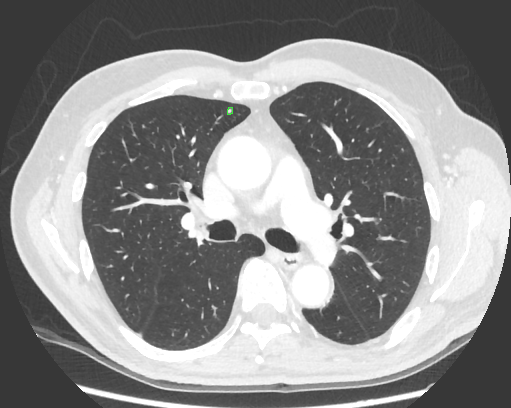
Chest CT, contrast-enhanced, axial image, lung window settings.
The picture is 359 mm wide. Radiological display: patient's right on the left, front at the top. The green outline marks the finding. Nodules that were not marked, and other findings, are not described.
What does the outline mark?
A lung nodule is seen in the right mid lung, anterior, peripheral; it measures about 4 mm on this slice.